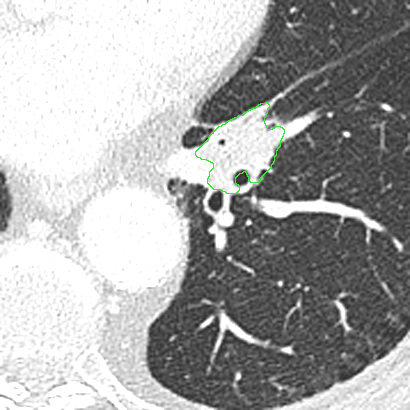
Chest CT, targeted transverse slice, lung window.
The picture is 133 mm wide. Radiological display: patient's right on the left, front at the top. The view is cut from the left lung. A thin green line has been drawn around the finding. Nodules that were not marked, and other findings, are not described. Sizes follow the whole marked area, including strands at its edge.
On this image: This slice shows a solid mass of about 32 x 22 mm in the left lung.
Conclusion: Left lung: solid mass, 32 mm.